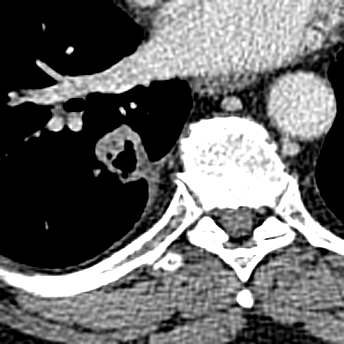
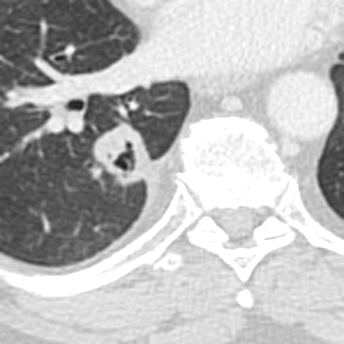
CT of the lungs, axial image, magnified, mediastinal window, then lung window.
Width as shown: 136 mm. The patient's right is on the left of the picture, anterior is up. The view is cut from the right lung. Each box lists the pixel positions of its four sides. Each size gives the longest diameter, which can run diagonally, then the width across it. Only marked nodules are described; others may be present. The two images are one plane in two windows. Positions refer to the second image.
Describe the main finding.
This slice shows a solid nodule of about 26 x 24 mm in the right lung.
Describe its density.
A small air space lies inside it, an air bronchogram or a cavity.
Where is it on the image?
Its bounding box is left=92, top=122, right=154, bottom=188.